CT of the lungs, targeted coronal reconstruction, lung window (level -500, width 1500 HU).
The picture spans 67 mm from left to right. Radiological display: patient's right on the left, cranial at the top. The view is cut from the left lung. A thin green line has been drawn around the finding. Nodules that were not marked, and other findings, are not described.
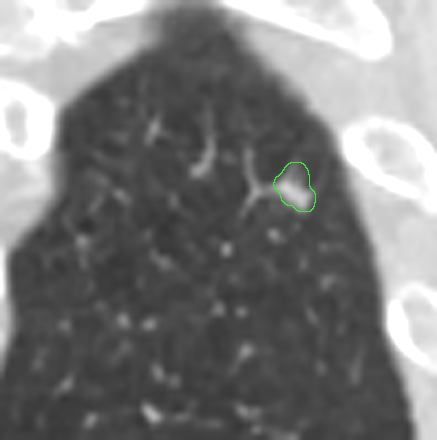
FINDINGS: This plane shows a nodule of about 7 by 5 mm in the left lung.
Conclusion: Nodule in the left lung, mean diameter 6 mm.